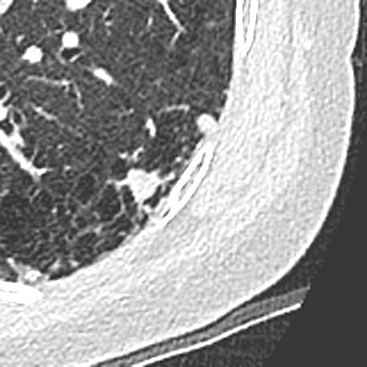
CT of the lungs, six magnified axial slices from top to bottom, lung window (level -600, width 1500 HU).
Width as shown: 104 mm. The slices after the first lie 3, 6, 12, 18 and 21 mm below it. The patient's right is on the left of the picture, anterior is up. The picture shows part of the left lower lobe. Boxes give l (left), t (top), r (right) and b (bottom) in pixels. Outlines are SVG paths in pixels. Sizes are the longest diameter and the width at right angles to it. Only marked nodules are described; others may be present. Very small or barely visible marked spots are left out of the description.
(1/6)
This slice shows three pulmonary nodules. (1) Nodule, 9 by 4 mm, in the left lung, outline M18 277L22 282H45L49 274L39 269H26Z. (2) 11 by 10 mm solid nodule in the left lower lobe, outline M158 171H131L128 174V183L138 204L156 195L162 182Z. (3) 6 mm nodule in the left lung, against the costal pleura, within l=198, t=114, r=218, b=133.
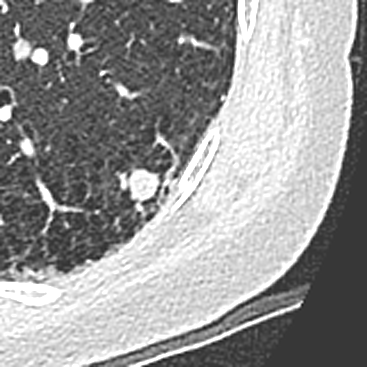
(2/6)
At least two nodules are seen on this slice. (1) Nodule, 7 mm, in the left lung, away from the chest wall, outline M28 41H19L14 46L16 60L22 61L31 55Z. (2) 13 by 9 mm solid nodule in the left lower lobe, outline M137 169L130 176V199L139 202L135 206L137 213H144L141 204L156 195L161 177L147 169Z.
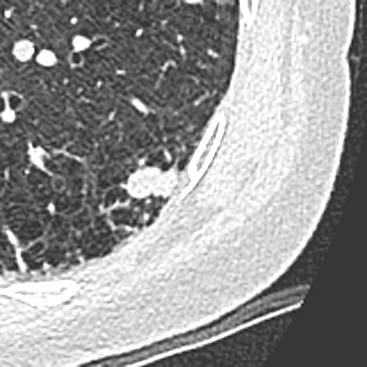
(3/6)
Two nodules are seen on this slice. (1) 6 mm nodule in the left lung, away from the chest wall, outline M19 41L14 48V56L18 60L29 61L35 50L31 44Z. (2) 16 by 11 mm solid nodule in the left lower lobe, in contact with the chest wall pleura, outline M179 163L169 171L159 166L141 167L130 176L128 190L141 200L151 195L167 197L177 185Z.
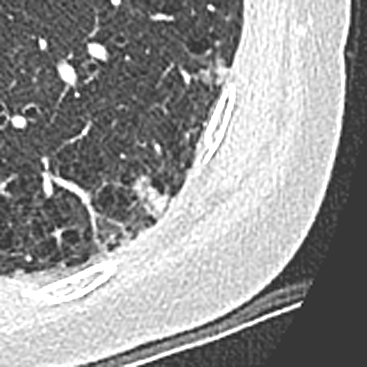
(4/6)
This slice shows two pulmonary nodules. (1) 14 by 9 mm solid nodule in the left lower lobe, outline M142 176L135 185V193L144 208L158 220L165 215L170 197L153 187L151 176Z. (2) Nodule, 10 by 9 mm, in the left lung, outline M220 53L198 72L211 88H219L231 72Z.
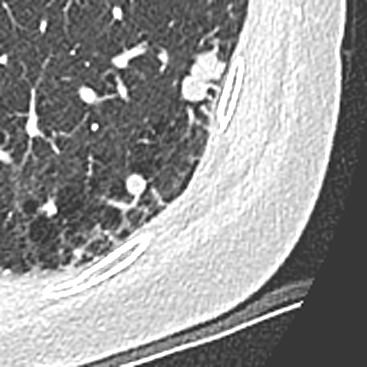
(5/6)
This slice shows two pulmonary nodules. (1) 7 mm solid nodule in the left lower lobe, outline M134 173L125 186L131 195H140L147 188V181L139 173Z. (2) Nodule, 17 by 10 mm, in the left lung, abutting the pleura, outline M217 48L196 56L180 88L187 101H204L211 83L224 77L227 65L216 58Z.
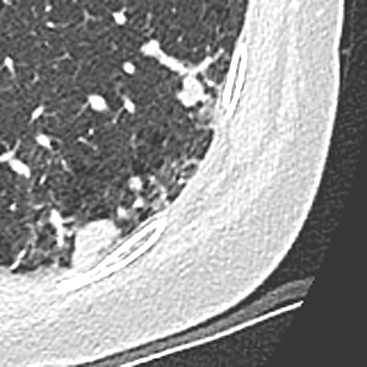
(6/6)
This slice shows three pulmonary nodules. (1) 18 by 12 mm solid nodule in the left lung, outline M122 231L108 217L86 222L73 233L68 262L78 268L95 265L104 249L122 238Z. (2) 6 mm solid nodule in the left lower lobe, within l=130, t=176, r=143, b=193. (3) Nodule, 11 by 9 mm, in the left lung, outline M184 75L174 99L188 111H193L204 99V85L194 75Z.
Impression: These slices show multiple nodules in the left lung.